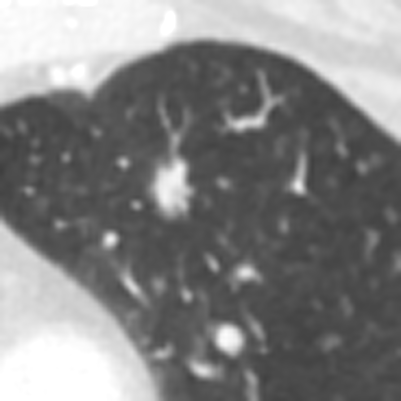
Thoracic CT, five enlarged axial slices from top to bottom, lung window settings.
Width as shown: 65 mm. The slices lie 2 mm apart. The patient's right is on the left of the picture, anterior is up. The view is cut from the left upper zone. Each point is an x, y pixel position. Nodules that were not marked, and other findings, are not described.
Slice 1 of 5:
Solid lung nodule in the upper zone of the left lung, about 10 x 7 mm.
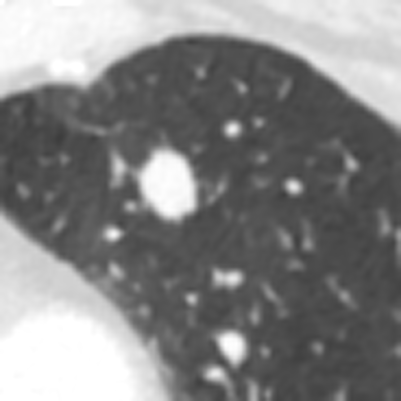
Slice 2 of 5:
This slice shows an ovoid solid lung nodule of about 11 x 8 mm in the upper zone of the left lung, away from the chest wall.
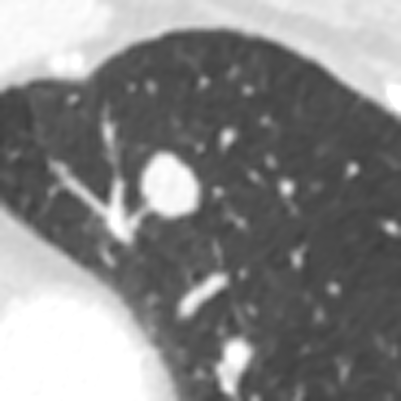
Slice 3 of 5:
There is a solid lung nodule in the left upper lung, away from the chest wall, measuring about 11 x 9 mm.
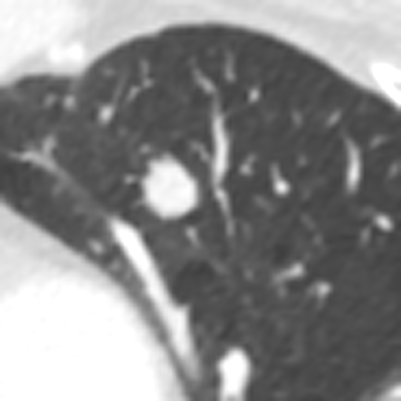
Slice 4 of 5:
This slice shows a solid lung nodule of about 9 mm in the upper zone of the left lung. It lies at (173, 192).
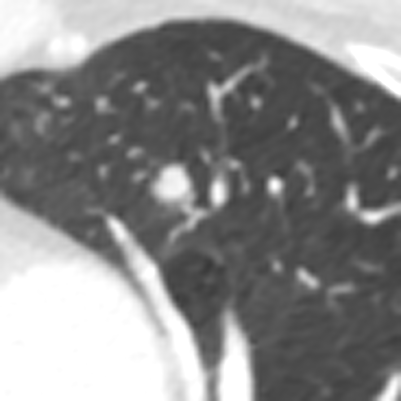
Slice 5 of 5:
This slice shows a solid lung nodule of about 6 mm in the left upper lung. It is larger on the slices above. Position: (172, 185).
Summary: Solid lung nodule in the left upper lung. It is 11 x 9 mm at its widest and spans 10 mm craniocaudally.